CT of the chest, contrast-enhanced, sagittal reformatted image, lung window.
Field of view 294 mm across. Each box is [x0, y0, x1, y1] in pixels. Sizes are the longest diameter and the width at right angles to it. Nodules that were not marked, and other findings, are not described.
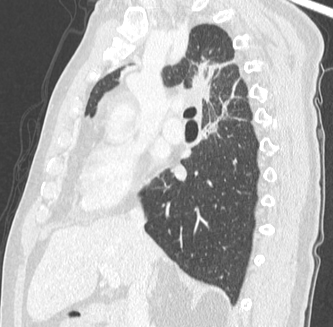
- Findings: There is a solid nodule in the upper zone, measuring about 2.0 x 1.8 cm.
- Appearance: It is dense throughout, with no ground-glass part.
- Position: [189, 75, 209, 93].